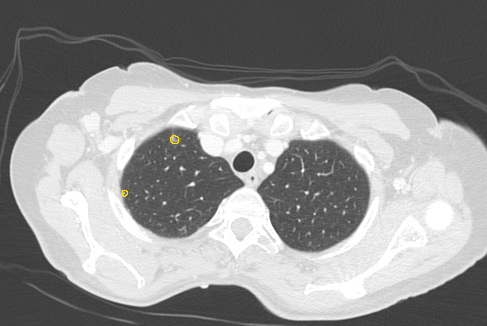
CT of the chest with intravenous contrast, axial image, lung window (level -600, width 1600 HU).
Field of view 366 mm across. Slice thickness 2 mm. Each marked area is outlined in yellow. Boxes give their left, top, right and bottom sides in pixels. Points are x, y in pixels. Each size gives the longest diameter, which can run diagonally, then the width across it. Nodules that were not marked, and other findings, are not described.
- Findings: Two nodules are seen on this slice. (1) Pulmonary nodule, 4 mm, in the right apical lung, abutting the pleura, at (124, 192). (2) 6 mm pulmonary nodule in the right apical lung, anteriorly, within left=171, top=136, right=177, bottom=142.
- Impression: Two pulmonary nodules in the right lung, the largest 6 mm on this slice.